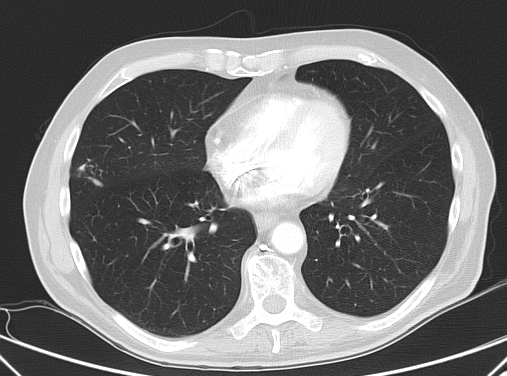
CT of the lungs with intravenous contrast, transverse slice, lung window settings.
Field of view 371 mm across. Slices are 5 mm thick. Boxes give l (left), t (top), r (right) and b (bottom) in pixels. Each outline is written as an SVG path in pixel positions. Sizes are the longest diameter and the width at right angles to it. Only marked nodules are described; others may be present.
- Findings: Two nodules are seen on this slice. (1) 6 mm nodule in the right lung, within l=79, t=164, r=87, b=172. (2) 14 by 4 mm nodule in the right lung, outline M87 177L100 188L103 187L102 183Z.
- Impression: Multiple pulmonary nodules in the right lung, up to 14 mm here.